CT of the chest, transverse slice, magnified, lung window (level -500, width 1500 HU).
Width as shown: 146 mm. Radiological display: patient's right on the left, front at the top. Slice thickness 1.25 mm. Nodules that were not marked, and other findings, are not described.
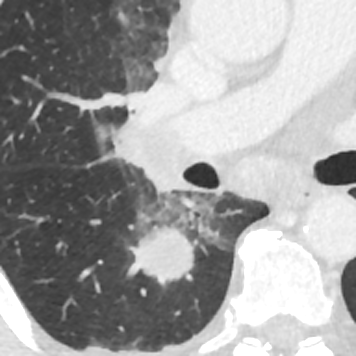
Findings: A solid mass is seen in the lung; it measures about 26 x 21 mm on this slice.